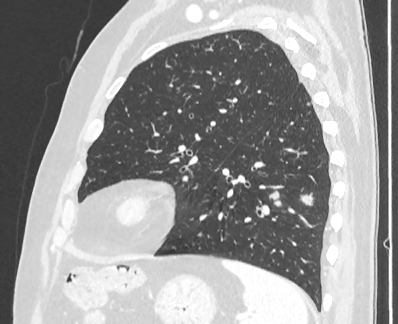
Chest CT, sagittal reconstruction, lung window.
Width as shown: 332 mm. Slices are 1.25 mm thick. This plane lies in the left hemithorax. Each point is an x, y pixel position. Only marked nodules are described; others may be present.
This plane shows three pulmonary nodules. (1) Solid nodule, 14 by 9 mm, in the left lower lobe, posteriorly, at (275, 196). (2) Solid nodule, 13 by 9 mm, in the left lower lobe, posteriorly, at (307, 199). (3) 3 mm nodule in the upper zone of the left lung, posterior, at (308, 103).